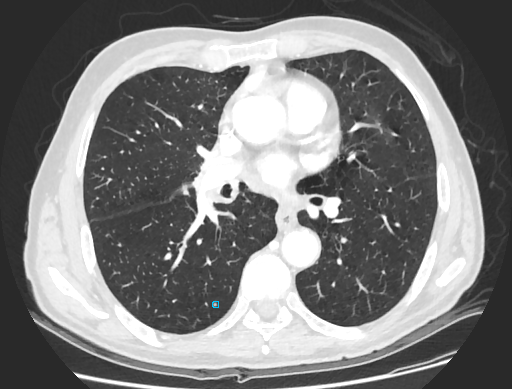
CT of the chest with intravenous contrast, axial slice, lung window.
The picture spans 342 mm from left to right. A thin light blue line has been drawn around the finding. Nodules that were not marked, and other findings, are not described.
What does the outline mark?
Nodule in the mid zone of the right lung, posterior, about 4 mm.